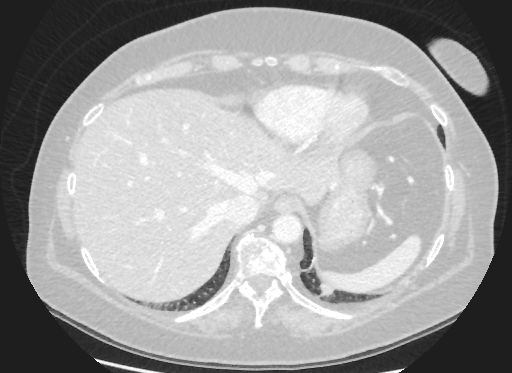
CT of the lungs, contrast-enhanced, whole-chest slice followed by magnified views.
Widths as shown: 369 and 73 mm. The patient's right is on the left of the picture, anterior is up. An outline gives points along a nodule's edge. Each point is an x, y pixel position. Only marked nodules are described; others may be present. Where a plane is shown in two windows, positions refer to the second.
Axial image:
There is a solid lung nodule in the left lower lung, measuring about 1.1 x 1.0 cm. Its edge follows 320,285 322,290 320,296 328,296 332,294 334,290 324,284.
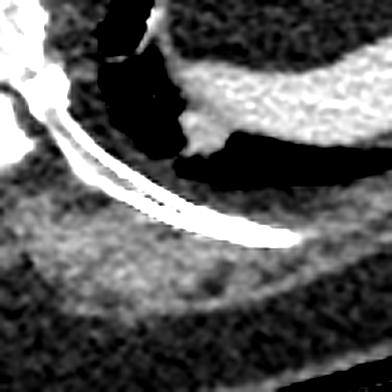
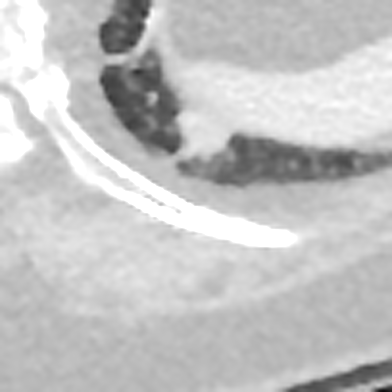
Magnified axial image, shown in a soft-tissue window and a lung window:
A solid lung nodule is seen in the left lower lung; it measures about 1.1 x 1.0 cm on this slice. On the soft-tissue window it remains visible, about 90 HU. Its outline runs through 177,117 184,136 179,160 209,160 225,152 232,137 228,131 194,112.
Impression: Solid lung nodule in the left lower lung, up to 1.1 cm on these images.